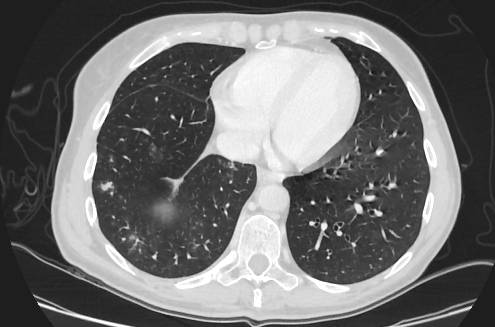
Thoracic CT, whole-chest slice followed by magnified views.
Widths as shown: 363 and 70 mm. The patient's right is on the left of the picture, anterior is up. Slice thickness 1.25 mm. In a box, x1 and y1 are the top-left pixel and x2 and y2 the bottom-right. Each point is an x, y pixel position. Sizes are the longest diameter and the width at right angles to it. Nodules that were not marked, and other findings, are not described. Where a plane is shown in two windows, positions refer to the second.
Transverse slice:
There are three pulmonary nodules on this slice. (1) 10 by 7 mm solid nodule in the right lower lobe, peripheral, within x1=101 y1=181 x2=113 y2=191. (2) 4 mm nodule in the right lower lung, peripheral, at (111, 159). (3) 5 mm solid nodule in the right lower lobe, posteriorly, at (131, 237).
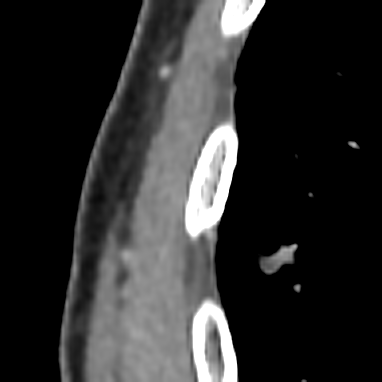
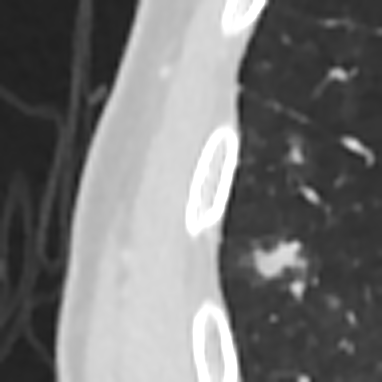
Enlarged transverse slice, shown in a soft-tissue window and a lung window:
There are two pulmonary nodules on this slice. (1) 10 by 7 mm solid nodule, close to the pleura, within x1=255 y1=240 x2=304 y2=281. (2) Nodule, 4 mm, close to the pleura, within x1=290 y1=145 x2=304 y2=166.
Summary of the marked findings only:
These slices show multiple nodules in the right lung.